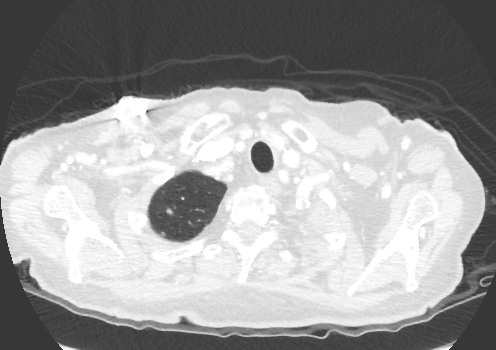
Chest CT with intravenous contrast, an overview slice, then enlarged views.
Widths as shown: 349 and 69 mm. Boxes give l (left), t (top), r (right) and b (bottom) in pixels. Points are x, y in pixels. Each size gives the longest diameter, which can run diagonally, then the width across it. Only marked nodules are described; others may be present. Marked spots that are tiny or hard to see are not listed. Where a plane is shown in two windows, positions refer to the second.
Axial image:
This slice shows two pulmonary nodules. (1) 3 mm nodule in the right lung, abutting the pleura, at (163, 234). (2) 5 mm nodule in the right lung, at (169, 211).
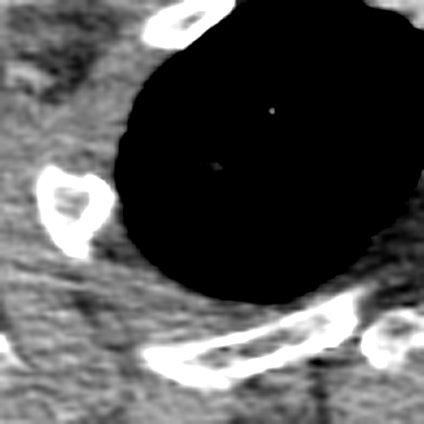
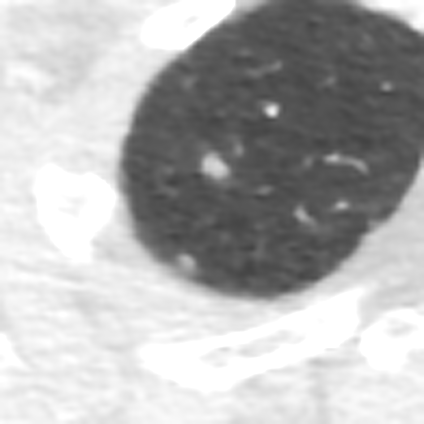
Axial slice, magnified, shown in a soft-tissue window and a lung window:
There is a nodule in the right lung, measuring about 5 mm. Position: l=204, t=156, r=228, b=181.
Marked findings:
These slices show multiple nodules in the right lung.